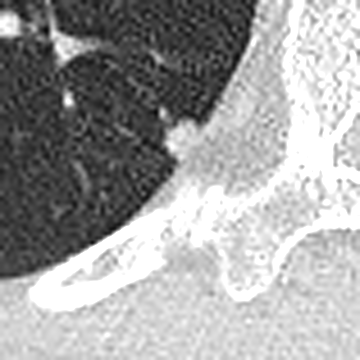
CT of the lungs, magnified axial slice, lung window.
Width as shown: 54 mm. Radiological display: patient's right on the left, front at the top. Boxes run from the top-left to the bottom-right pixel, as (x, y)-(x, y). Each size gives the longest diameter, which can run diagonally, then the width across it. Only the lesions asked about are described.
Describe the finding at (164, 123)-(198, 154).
Solid nodule, about 6 by 4 mm. It is dense throughout, with no ground-glass part.